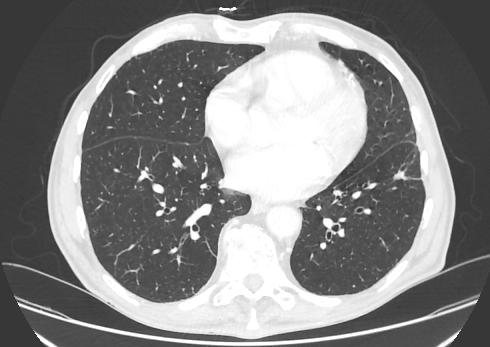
CT of the lungs, contrast-enhanced, transverse slice, lung window.
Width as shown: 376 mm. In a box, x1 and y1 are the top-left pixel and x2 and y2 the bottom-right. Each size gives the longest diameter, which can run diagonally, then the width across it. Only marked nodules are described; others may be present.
Findings: Solid pulmonary nodule in the left lower lung, peripheral, about 11 x 10 mm. Its bounding box is x1=394 y1=169 x2=407 y2=180.
Summary: Solid pulmonary nodule in the left lower lung, 11 mm.